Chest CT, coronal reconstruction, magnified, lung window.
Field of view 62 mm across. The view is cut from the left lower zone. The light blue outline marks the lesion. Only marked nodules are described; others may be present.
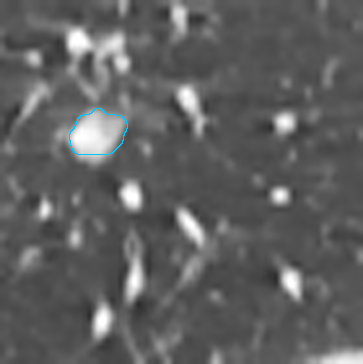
- Findings: A solid nodule is seen in the left lower lung; it measures about 10 x 8 mm on this plane.